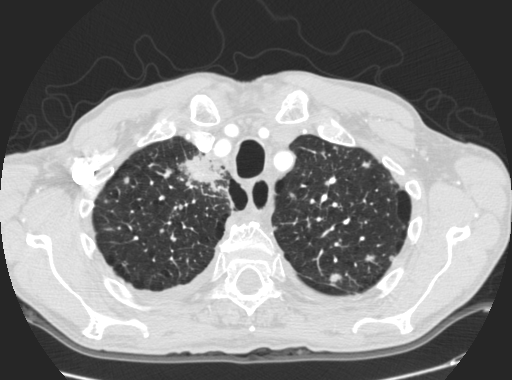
Chest CT with intravenous contrast, transverse slice, lung window.
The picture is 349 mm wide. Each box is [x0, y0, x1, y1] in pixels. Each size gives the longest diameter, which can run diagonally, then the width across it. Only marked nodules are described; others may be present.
This slice shows a solid nodule of about 8 x 6 mm in the left upper zone, posteriorly, peripheral. It is of uniform soft-tissue density and hides the vessels within it. Its bounding box is [330, 274, 341, 282].